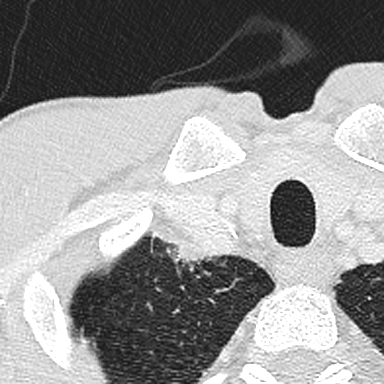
Thoracic CT, seven enlarged axial slices from top to bottom, lung window settings.
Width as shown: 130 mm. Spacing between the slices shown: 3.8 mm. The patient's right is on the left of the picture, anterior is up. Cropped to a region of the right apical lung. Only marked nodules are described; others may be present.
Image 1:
There is a solid pulmonary nodule in the right apical zone, measuring about 1.1 x 0.6 cm. This slice passes near its upper edge.
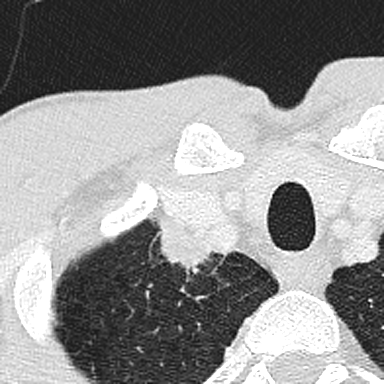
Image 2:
About 2.2 x 1.4 cm here.
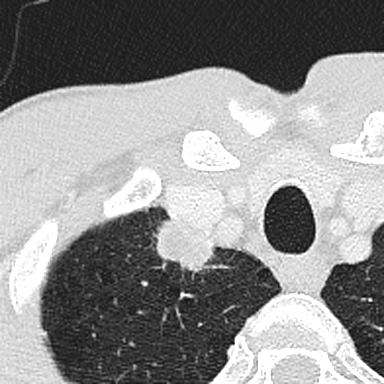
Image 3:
At this level it is about 2.0 x 1.8 cm. It is dense throughout, with no ground-glass part.
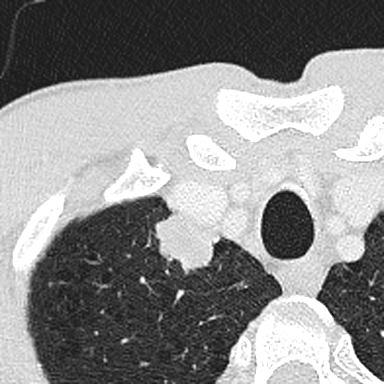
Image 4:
The pulmonary nodule measures about 2.1 x 1.9 cm here.
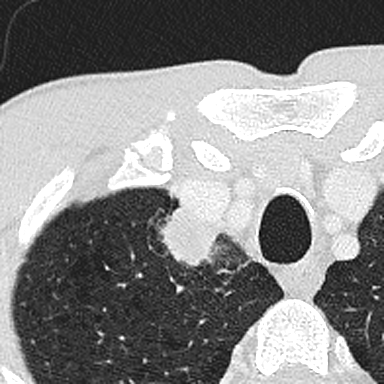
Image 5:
At this level it is about 2.1 x 2.0 cm.
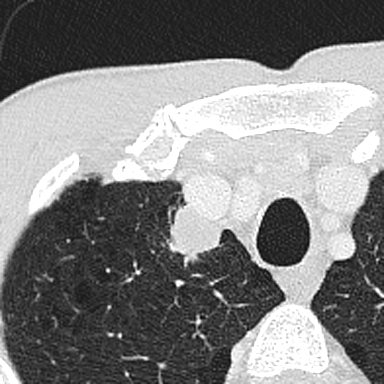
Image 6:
It measures about 1.9 x 1.7 cm on this slice.
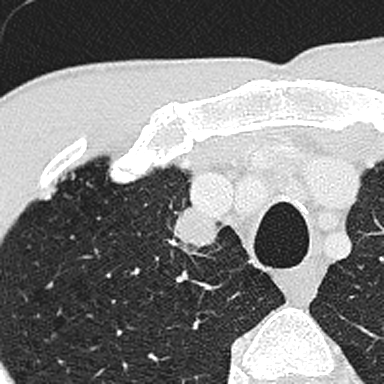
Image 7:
The pulmonary nodule measures about 1.5 x 1.2 cm here. This slice passes near its lower edge.
Summary: Solid pulmonary nodule in the apical zone of the right lung. It measures 2.1 x 1.9 cm on its widest slice and 26 mm from top to bottom, volume about 5 mL.